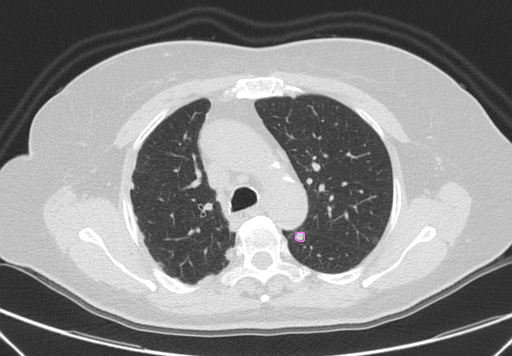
Chest CT, transverse slice, lung window settings.
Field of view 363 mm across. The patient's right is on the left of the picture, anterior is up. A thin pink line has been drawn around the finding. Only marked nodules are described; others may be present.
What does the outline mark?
There is a solid lung nodule in the left upper lung, posterior, measuring about 6 mm.
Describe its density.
It is of uniform soft-tissue density and hides the vessels within it.